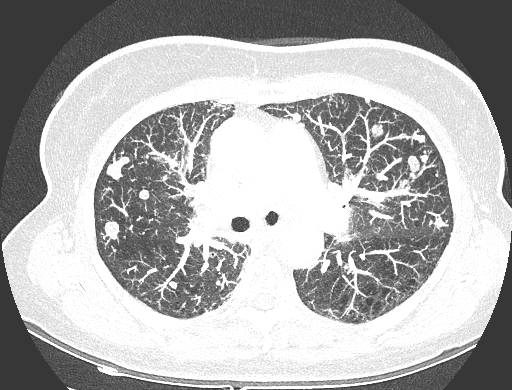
Thoracic CT, contrast-enhanced, axial maximum intensity projection, 8 mm slab, lung window settings.
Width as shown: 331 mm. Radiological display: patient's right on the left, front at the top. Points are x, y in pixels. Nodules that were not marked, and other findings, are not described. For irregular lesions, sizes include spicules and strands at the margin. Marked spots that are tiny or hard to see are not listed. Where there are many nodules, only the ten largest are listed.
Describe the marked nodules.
Numerous pulmonary nodules are seen on this projection. (1) 1.3 x 1.0 cm nodule in the right mid lung, at (112, 228). (2) Solid nodule, 1.9 x 1.2 cm, in the right lung, at (115, 170). (3) 0.8 x 0.7 cm nodule in the right lung, at (145, 194). (4) 0.7 x 0.5 cm nodule in the right lung, posteriorly, at (172, 284). (5) 0.4 x 0.3 cm nodule in the right mid lung, posteriorly, at (219, 284). (6) Nodule, 0.7 x 0.6 cm, in the mid zone of the left lung, anterior, at (297, 117). (7) 1.0 x 1.0 cm nodule in the left mid zone, anterior, at (377, 130). (8) 2.0 x 1.3 cm cluster of touching nodules or irregular nodule in the left lung, at (413, 161). (9) Nodule, 1.0 x 0.7 cm, in the left lung, anteriorly, at (421, 139). (10) Cluster of touching nodules or irregular nodule, 1.1 x 0.9 cm, in the left lung, at (439, 223).